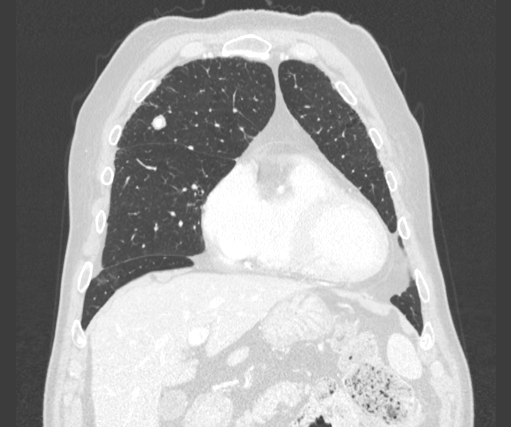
CT of the chest, coronal reformatted image, lung window.
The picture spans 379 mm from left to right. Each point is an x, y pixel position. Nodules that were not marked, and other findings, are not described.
{"findings": "A nodule is seen in the right upper lobe; it measures about 13 by 11 mm on this plane.", "position": "It lies at (159, 122).", "impression": "Nodule in the right upper lobe, 13 mm."}